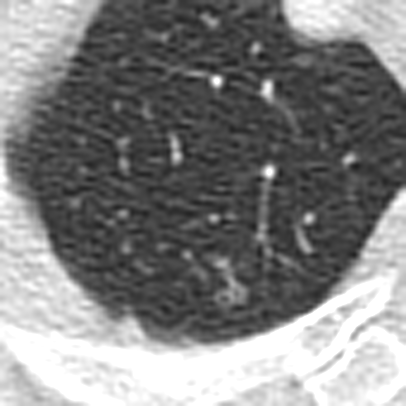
CT of the lungs, enlarged axial image, lung window.
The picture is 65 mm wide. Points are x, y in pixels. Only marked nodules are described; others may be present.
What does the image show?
There is a nodule in the lung, measuring about 5 mm.
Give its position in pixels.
Location on the image: (236, 298).